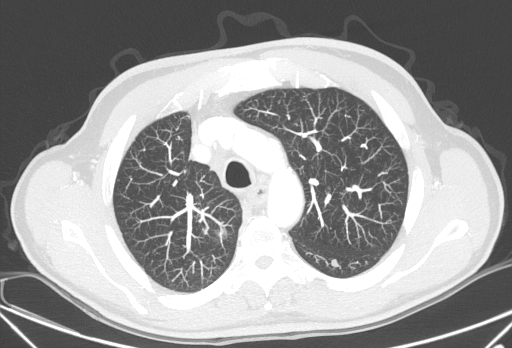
Thoracic CT with intravenous contrast, axial maximum intensity projection, 11 mm slab, lung window.
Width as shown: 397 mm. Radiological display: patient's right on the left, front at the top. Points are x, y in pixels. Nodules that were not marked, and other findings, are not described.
Description: Solid nodule in the left upper lung, posteriorly, about 0.6 x 0.5 cm. Location on the image: (334, 263).
Conclusion: Solid nodule in the left upper lung, 0.5 cm in average diameter.